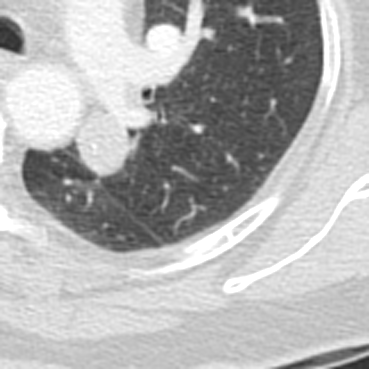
CT of the lungs, magnified axial slice, lung window settings.
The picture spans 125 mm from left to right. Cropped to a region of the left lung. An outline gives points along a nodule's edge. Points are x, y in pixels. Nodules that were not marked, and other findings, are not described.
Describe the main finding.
This slice shows a solid nodule of about 24 by 18 mm in the left lung.
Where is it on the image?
Outline: 94,112 82,126 77,145 84,162 101,179 110,179 124,167 129,153 129,133 118,118 103,112.